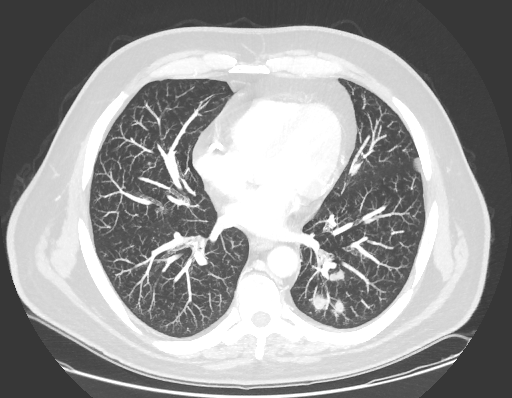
Chest CT with intravenous contrast, 10 mm axial MIP, lung window.
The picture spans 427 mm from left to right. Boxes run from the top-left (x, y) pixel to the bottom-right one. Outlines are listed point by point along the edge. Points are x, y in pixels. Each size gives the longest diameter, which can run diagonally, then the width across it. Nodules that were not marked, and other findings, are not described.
Findings: There are six pulmonary nodules on this projection. (1) Solid nodule, 1.8 x 1.5 cm, in the left lung, posteriorly, outline 316,292 311,299 313,306 319,312 321,310 327,310 326,309 328,306 327,304 329,302 329,298 325,297 322,294 320,295 319,292. (2) Nodule, 0.4 x 0.3 cm, in the left lung, posterior, at (332, 310). (3) Nodule, 0.4 x 0.3 cm, in the left lung, posteriorly, at (336, 316). (4) Solid nodule, 1.5 x 1.1 cm, in the left lower lobe, posteriorly, outline 342,269 341,270 340,268 335,273 331,274 328,277 328,279 331,282 336,281 338,282 344,280 344,272. (5) 1.4 x 0.8 cm solid nodule in the left lower lobe, posterior, within (334, 299) to (342, 314). (6) 1.4 x 0.8 cm solid nodule in the left lower lung, within (350, 163) to (360, 176).
Summary: Six pulmonary nodules in the left lung, the largest 1.8 cm on this projection.